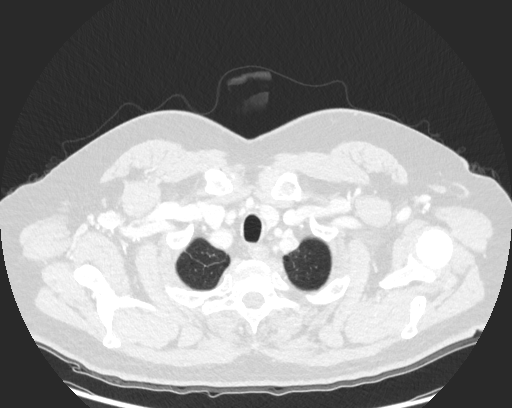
CT of the lungs, contrast-enhanced, five axial slices from top to bottom, lung window settings.
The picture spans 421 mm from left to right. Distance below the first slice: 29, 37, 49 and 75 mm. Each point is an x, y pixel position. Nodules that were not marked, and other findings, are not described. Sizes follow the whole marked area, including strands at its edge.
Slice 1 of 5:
No nodule is recorded at this level.
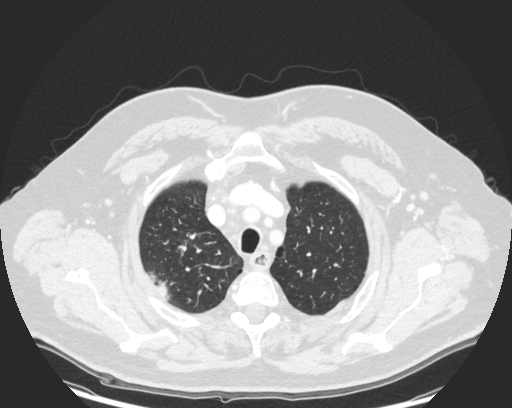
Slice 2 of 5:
There is a solid pulmonary nodule in the upper zone of the right lung, posteriorly, measuring about 3.0 x 1.1 cm. It is larger on the slices below. Location on the image: (162, 287).
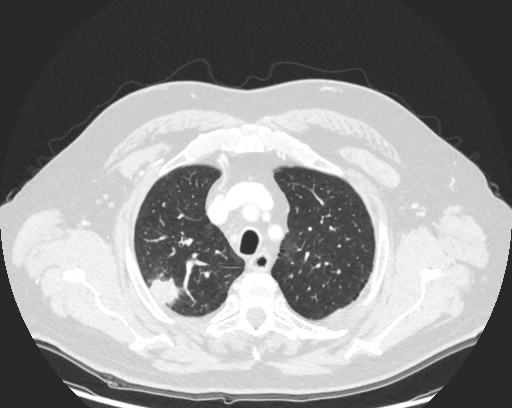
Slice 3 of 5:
It measures about 2.6 x 2.2 cm on this slice. Location on the image: (166, 291).
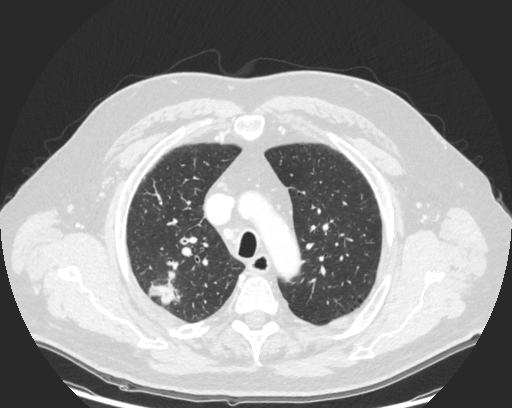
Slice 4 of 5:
It measures about 2.4 x 2.0 cm on this slice. Location on the image: (166, 291).
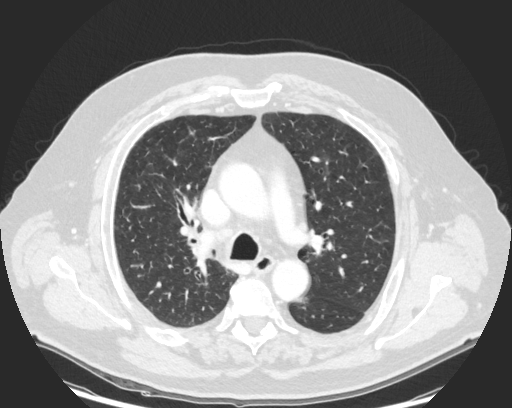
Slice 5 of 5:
No nodule is recorded at this level.
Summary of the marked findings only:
Solid pulmonary nodule in the right upper lung, up to 3.0 cm on these images.